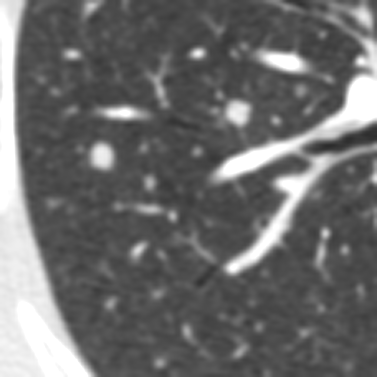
CT of the chest, enlarged axial slice, lung window (level -550, width 1400 HU).
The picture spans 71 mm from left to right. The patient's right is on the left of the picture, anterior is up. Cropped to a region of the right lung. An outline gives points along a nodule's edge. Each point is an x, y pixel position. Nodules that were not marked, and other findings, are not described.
Two nodules are seen on this slice. (1) Lung nodule, 0.5 x 0.4 cm, in the right lung, outline 97,146 93,163 103,171 111,166 111,150. (2) 0.5 x 0.4 cm lung nodule in the right lung, surrounded by aerated lung, outline 237,99 228,108 228,122 244,125 247,107.